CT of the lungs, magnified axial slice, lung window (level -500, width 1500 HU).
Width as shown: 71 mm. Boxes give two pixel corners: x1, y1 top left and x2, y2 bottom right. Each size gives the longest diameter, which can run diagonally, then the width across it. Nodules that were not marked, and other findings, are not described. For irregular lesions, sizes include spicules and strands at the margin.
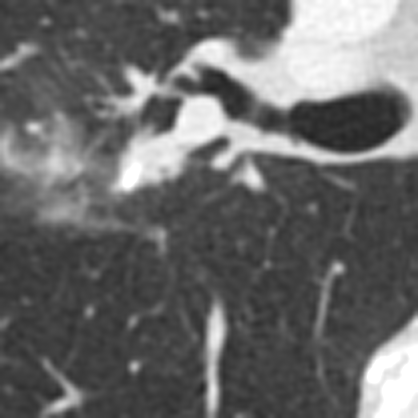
- Findings: This slice shows two pulmonary nodules. (1) 20 x 11 mm solid nodule, within x1=28 y1=117 x2=90 y2=232. (2) 10 x 10 mm solid lesion, within x1=129 y1=137 x2=186 y2=184.
- Impression: Multiple pulmonary nodules, up to 20 mm here.